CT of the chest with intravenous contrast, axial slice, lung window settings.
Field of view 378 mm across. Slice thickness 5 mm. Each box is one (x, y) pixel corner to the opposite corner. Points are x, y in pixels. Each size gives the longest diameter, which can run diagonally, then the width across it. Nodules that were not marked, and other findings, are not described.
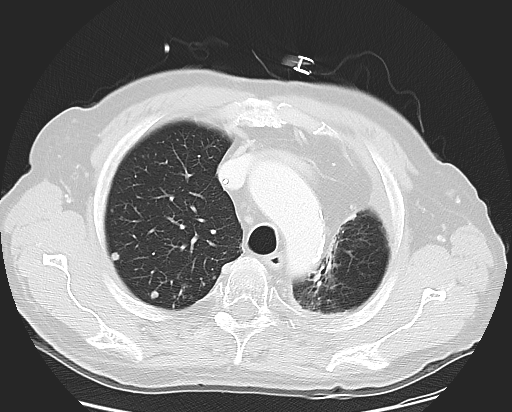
On this image: There are three pulmonary nodules on this slice. (1) 6 mm pulmonary nodule in the right upper zone, posteriorly, in contact with the chest wall pleura, within (111, 254) to (118, 260). (2) 7 mm pulmonary nodule in the upper zone of the right lung, posterior, subpleural, within (150, 291) to (159, 298). (3) Pulmonary nodule, 3 mm, in the right upper lung, posteriorly, at (213, 278).
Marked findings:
Multiple pulmonary nodules in the right lung, up to 7 mm here.